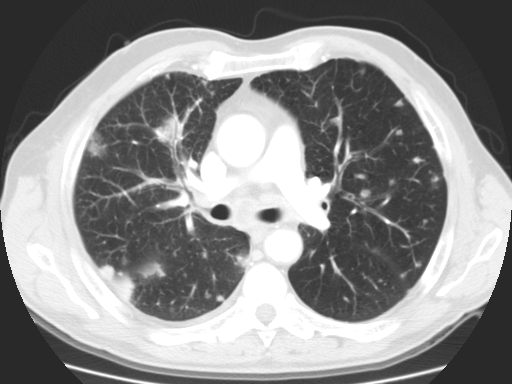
CT of the lungs with intravenous contrast, six axial slices from top to bottom, lung window (level -550, width 1400 HU).
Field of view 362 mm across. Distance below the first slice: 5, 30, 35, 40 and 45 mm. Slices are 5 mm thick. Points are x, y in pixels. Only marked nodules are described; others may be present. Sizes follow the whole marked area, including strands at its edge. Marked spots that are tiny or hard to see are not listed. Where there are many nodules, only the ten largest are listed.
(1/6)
This slice shows many nodules. (1) 17 by 13 mm nodule in the mid zone of the right lung, against the costal pleura, at (98, 147). (2) Solid nodule, 30 by 15 mm, in the right lung, posteriorly, at (124, 284). (3) 17 by 12 mm nodule in the mid zone of the right lung, posteriorly, at (147, 271). (4) 25 by 22 mm nodule in the right mid zone, anterior, at (172, 131). (5) 13 by 10 mm nodule in the right mid zone, posterior, at (243, 258). (6) Nodule, 8 mm, in the left mid zone, surrounded by aerated lung, at (364, 194). (7) Nodule, 7 mm, in the mid zone of the left lung, anterior, subpleural, at (399, 103). (8) 5 mm nodule in the left mid lung, anterior, at (399, 133). (9) Nodule, 5 mm, in the left mid zone, at (416, 160). (10) 5 mm nodule in the left mid lung, at (435, 179).
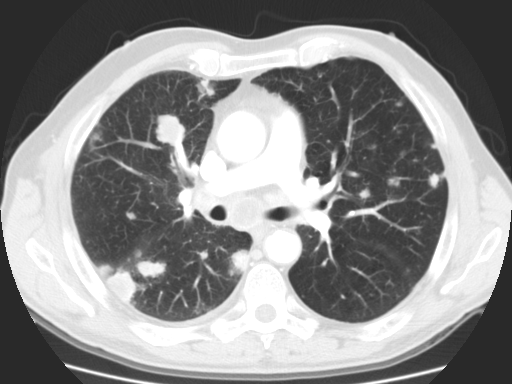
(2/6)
This slice shows many lesions. (1) Nodule, 10 by 8 mm, in the mid zone of the right lung, at (98, 136). (2) Solid lung mass, 34 by 17 mm, in the right lung, posteriorly, at (122, 283). (3) Nodule, 8 by 5 mm, in the mid zone of the right lung, surrounded by aerated lung, at (130, 215). (4) 28 by 18 mm irregular nodule or cluster of touching nodules in the right mid lung, posterior, away from the chest wall, at (149, 268). (5) 25 by 21 mm nodule in the right mid zone, anterior, at (170, 131). (6) Nodule, 7 mm, in the right mid zone, posterior, away from the chest wall, at (204, 255). (7) 15 by 11 mm nodule in the right mid zone, anteriorly, abutting the mediastinal or hilar structures, at (206, 88). (8) Cluster of touching nodules or irregular nodule, 22 by 13 mm, in the right mid zone, posteriorly, abutting the mediastinal or hilar structures, at (239, 261). (9) 7 mm nodule in the mid zone of the left lung, away from the chest wall, at (366, 194). (10) 12 by 7 mm nodule in the mid zone of the left lung, close to the pleura, at (435, 178).
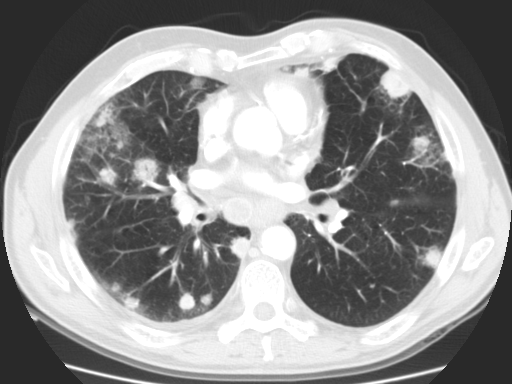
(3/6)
Numerous pulmonary nodules are seen on this slice. (1) Nodule, 20 by 11 mm, in the right lung, anterior, at (106, 114). (2) 13 by 12 mm nodule in the right mid lung, away from the chest wall, at (107, 174). (3) 20 by 15 mm nodule in the mid zone of the right lung, away from the chest wall, at (146, 168). (4) 20 by 15 mm nodule in the right lung, at (182, 201). (5) Nodule, 14 by 12 mm, in the right mid lung, posteriorly, at (187, 302). (6) 10 by 9 mm nodule in the right mid zone, posteriorly, at (206, 299). (7) Nodule, 13 by 12 mm, in the mid zone of the right lung, posteriorly, at (238, 246). (8) Nodule, 24 by 18 mm, in the left mid zone, anterior, against the costal pleura, at (396, 88). (9) Nodule, 14 by 12 mm, in the mid zone of the left lung, in contact with the chest wall pleura, at (419, 142). (10) Nodule, 18 by 13 mm, in the mid zone of the left lung, posteriorly, in contact with the chest wall pleura, at (432, 258).
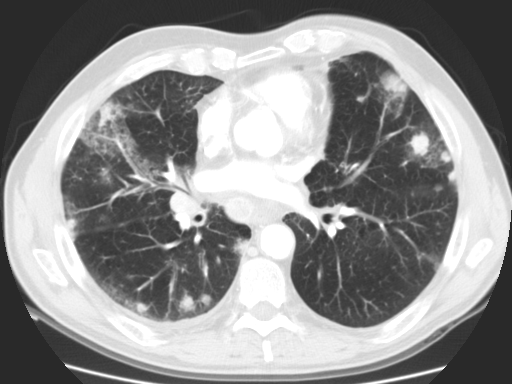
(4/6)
This slice shows at least 12 nodules. (1) 16 by 7 mm irregular nodule or cluster of touching nodules in the right lung, at (73, 224). (2) Nodule, 11 by 9 mm, in the right mid lung, at (105, 175). (3) Nodule, 16 by 12 mm, in the right lung, anteriorly, at (109, 111). (4) Nodule, 20 by 14 mm, in the right lung, at (180, 202). (5) 12 by 9 mm nodule in the right mid lung, posterior, at (188, 303). (6) 9 mm nodule in the right mid lung, posterior, at (206, 299). (7) 15 by 8 mm nodule in the right mid zone, posteriorly, at (239, 247). (8) Nodule, 20 by 15 mm, in the left mid lung, anterior, in contact with the chest wall pleura, at (393, 83). (9) 18 by 13 mm nodule in the left mid zone, abutting the pleura, at (420, 141). (10) Nodule, 8 by 6 mm, in the mid zone of the left lung, in contact with the chest wall pleura, at (445, 156).
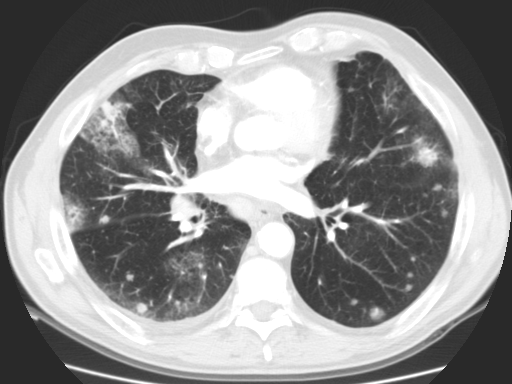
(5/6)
This slice shows many nodules. (1) 26 by 16 mm nodule in the right lung, in contact with the chest wall pleura, at (75, 214). (2) Nodule, 7 by 5 mm, in the right lung, away from the chest wall, at (105, 219). (3) 18 by 16 mm nodule in the right lung, anterior, at (112, 110). (4) 8 by 6 mm nodule in the right lung, posterior, surrounded by aerated lung, at (130, 275). (5) Nodule, 19 by 15 mm, in the right lung, at (185, 206). (6) Nodule, 7 by 4 mm, in the left lung, posterior, at (355, 301). (7) 12 by 11 mm nodule in the left lung, posteriorly, abutting the pleura, at (375, 313). (8) Nodule, 6 by 4 mm, in the left lung, posterior, at (410, 273). (9) 16 by 14 mm nodule in the left mid lung, in contact with the chest wall pleura, at (428, 157). (10) Nodule, 7 mm, in the left lung, at (437, 187).
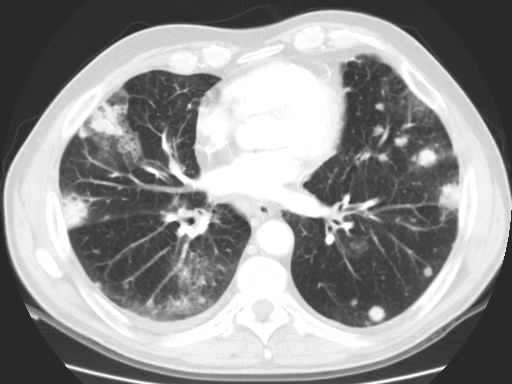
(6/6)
This slice shows many lesions. (1) Nodule, 24 by 21 mm, in the right lung, abutting the pleura, at (75, 209). (2) Lung mass, 38 by 27 mm, in the right lung, anteriorly, in contact with the chest wall pleura, at (106, 120). (3) 6 mm nodule in the right lung, posterior, close to the pleura, at (202, 300). (4) Nodule, 14 by 12 mm, in the left lung, posteriorly, abutting the pleura, at (376, 315). (5) Nodule, 10 by 8 mm, in the left lung, anteriorly, surrounded by aerated lung, at (378, 132). (6) Nodule, 6 mm, in the left lung, away from the chest wall, at (384, 159). (7) 10 by 6 mm nodule in the left lung, away from the chest wall, at (401, 141). (8) 16 by 14 mm nodule in the mid zone of the left lung, abutting the pleura, at (427, 159). (9) 9 by 7 mm nodule in the left lung, posterior, close to the pleura, at (427, 272). (10) Nodule, 19 by 14 mm, in the left lung, at (449, 197).
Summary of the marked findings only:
Multiple pulmonary lesions in both lungs.